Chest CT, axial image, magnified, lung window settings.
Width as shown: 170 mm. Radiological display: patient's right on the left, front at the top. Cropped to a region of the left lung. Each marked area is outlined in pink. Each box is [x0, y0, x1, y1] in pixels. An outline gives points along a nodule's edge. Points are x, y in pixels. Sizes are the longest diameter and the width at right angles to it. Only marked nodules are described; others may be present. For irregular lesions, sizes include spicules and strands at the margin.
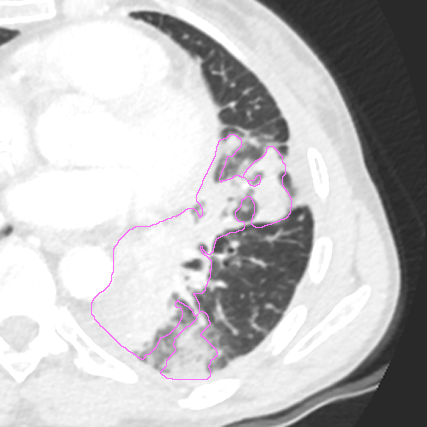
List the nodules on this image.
At least two lesions are seen on this slice. (1) Group of merging nodules or irregular mass, 9.8 x 4.6 cm, in the left lung, within [93, 136, 289, 357]. (2) 2.9 x 1.8 cm cluster of touching nodules or irregular nodule in the left lung, outline 204,314 200,313 198,319 176,339 177,352 171,357 168,366 162,372 167,376 206,377 208,375 206,365 215,353 198,335 208,323.